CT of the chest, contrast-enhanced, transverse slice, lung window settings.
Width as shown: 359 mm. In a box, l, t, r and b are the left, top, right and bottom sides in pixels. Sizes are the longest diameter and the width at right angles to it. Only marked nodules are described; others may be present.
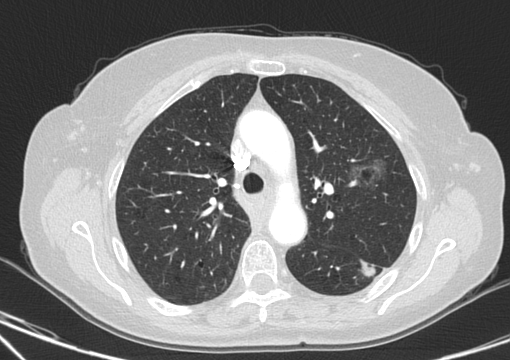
Description: A solid lung nodule is seen in the left lung, posteriorly; it measures about 15 by 10 mm on this slice. It is larger on the slices below. Position: l=359, t=260, r=375, b=277.